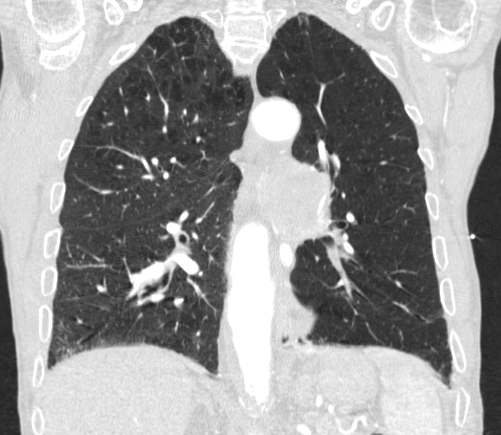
CT of the chest, coronal reconstruction, lung window (level -500, width 1500 HU).
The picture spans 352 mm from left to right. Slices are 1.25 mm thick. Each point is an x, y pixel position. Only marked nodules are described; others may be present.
Solid mass in the left lung, about 53 x 46 mm. Location on the image: (292, 200).